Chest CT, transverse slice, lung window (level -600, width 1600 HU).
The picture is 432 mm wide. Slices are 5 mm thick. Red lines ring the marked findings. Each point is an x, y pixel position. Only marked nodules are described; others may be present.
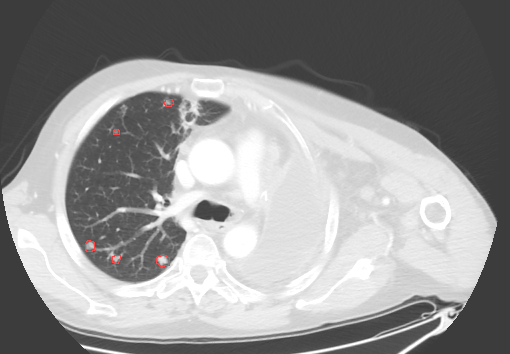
FINDINGS: Five nodules are seen on this slice. (1) 8 mm pulmonary nodule in the right lung, posteriorly, subpleural, at (90, 245). (2) 4 mm pulmonary nodule in the right lung, anteriorly, at (116, 131). (3) Pulmonary nodule, 6 mm, in the right lung, posterior, at (115, 259). (4) Pulmonary nodule, 11 by 9 mm, posteriorly, in contact with the chest wall pleura, at (163, 260). (5) Pulmonary nodule, 6 mm, anteriorly, subpleural, at (168, 102).
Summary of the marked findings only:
Multiple pulmonary nodules, up to 11 mm here.